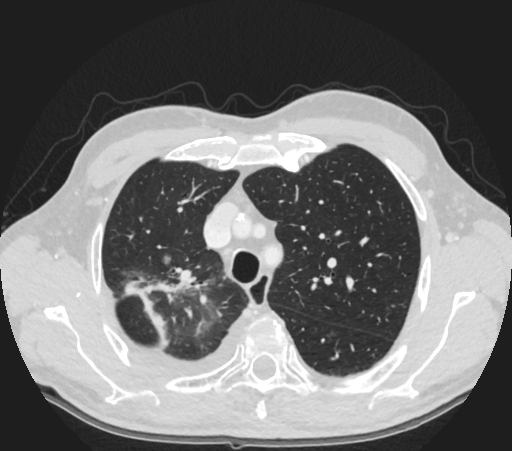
Thoracic CT with intravenous contrast, transverse slice, lung window (level -450, width 1500 HU).
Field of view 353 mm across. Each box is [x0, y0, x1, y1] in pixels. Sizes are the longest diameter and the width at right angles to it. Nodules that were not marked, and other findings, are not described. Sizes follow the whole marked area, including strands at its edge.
{"findings": "At least two lesions are seen on this slice. (1) Irregular mass or group of merging nodules, 5.2 x 4.0 cm, in the right upper lobe, within [126, 282, 185, 349]. (2) 0.6 x 0.6 cm ground-glass nodule in the right upper lobe, away from the chest wall, within [163, 256, 171, 264]."}